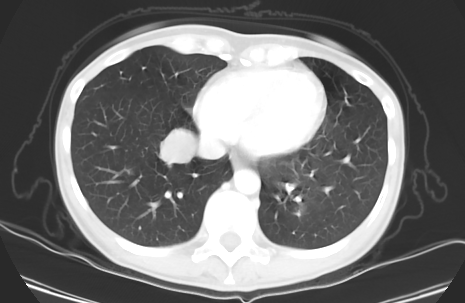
Chest CT, contrast-enhanced, axial image through the lower lungs, lung window.
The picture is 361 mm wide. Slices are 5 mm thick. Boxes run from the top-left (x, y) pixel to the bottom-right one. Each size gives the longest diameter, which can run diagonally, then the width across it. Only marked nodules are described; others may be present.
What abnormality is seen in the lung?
This slice shows a solid mass of about 3.3 x 2.8 cm in the right lower zone.
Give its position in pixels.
It lies within (161, 128) to (199, 164).